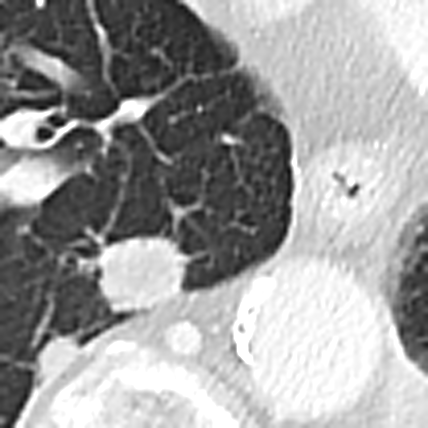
Chest CT, targeted axial slice, lung window.
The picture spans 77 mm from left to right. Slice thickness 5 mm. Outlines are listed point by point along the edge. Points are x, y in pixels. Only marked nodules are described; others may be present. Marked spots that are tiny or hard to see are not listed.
This slice shows a solid pulmonary nodule of about 1.3 x 1.2 cm. Its outline runs through 162,243 146,243 128,256 115,279 116,298 139,312 171,303 184,289 184,274.